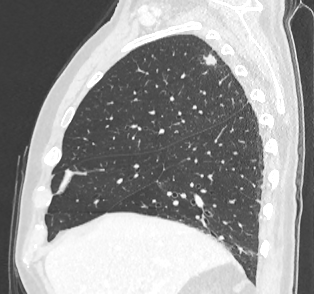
CT of the chest, sagittal reformat, lung window settings.
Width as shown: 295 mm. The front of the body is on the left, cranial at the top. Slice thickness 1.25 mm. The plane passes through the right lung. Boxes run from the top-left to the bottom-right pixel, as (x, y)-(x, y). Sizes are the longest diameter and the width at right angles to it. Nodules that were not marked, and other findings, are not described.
Solid lung nodule in the upper zone of the right lung, posteriorly, about 13 x 9 mm. It is of uniform soft-tissue density and hides the vessels within it. It lies within (204, 56)-(217, 64).